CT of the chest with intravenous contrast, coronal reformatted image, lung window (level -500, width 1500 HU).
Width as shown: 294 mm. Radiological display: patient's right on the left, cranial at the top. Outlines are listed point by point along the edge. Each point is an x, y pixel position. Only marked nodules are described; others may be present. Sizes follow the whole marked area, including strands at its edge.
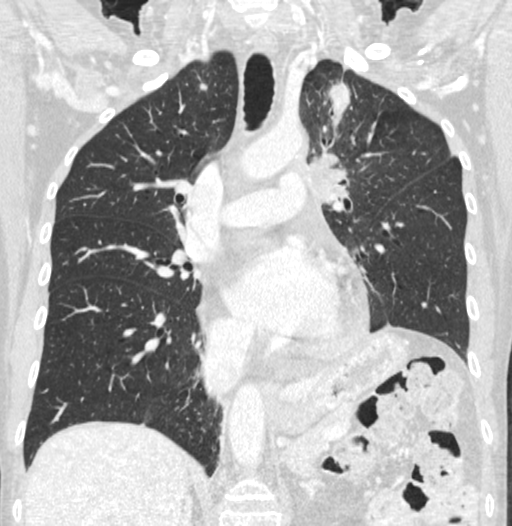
On this image: This plane shows two pulmonary lesions. (1) Nodule, 4 mm, in the right upper lobe, at (203, 87). (2) 36 by 26 mm solid mass in the left upper lobe, outline (290, 167) (290, 173) (300, 173) (312, 194) (345, 194) (338, 185) (341, 172) (328, 168) (336, 159) (325, 153) (315, 165) (307, 165) (302, 158) (296, 167).
Summary: Two pulmonary lesions, one in each lung, the largest 36 mm on this plane.